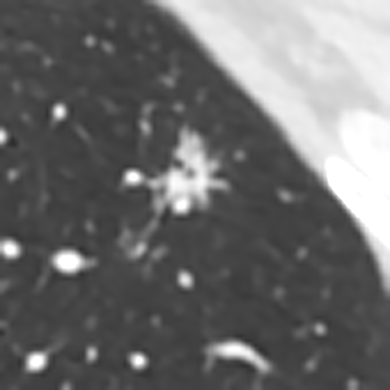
Chest CT, targeted axial slice, lung window.
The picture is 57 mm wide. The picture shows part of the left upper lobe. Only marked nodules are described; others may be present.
There is a solid nodule in the left upper lobe, measuring about 10 x 7 mm.